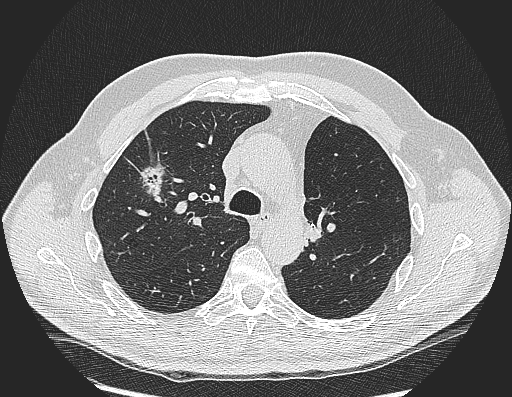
Thoracic CT, transverse slice through the upper lungs, lung window settings.
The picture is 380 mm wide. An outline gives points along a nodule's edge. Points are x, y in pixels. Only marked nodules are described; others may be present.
FINDINGS: Solid pulmonary nodule in the right upper lobe, about 25 by 18 mm. Its edge follows 160,164 158,164 155,167 148,167 141,173 144,184 149,189 147,192 153,196 159,196 161,193 164,168.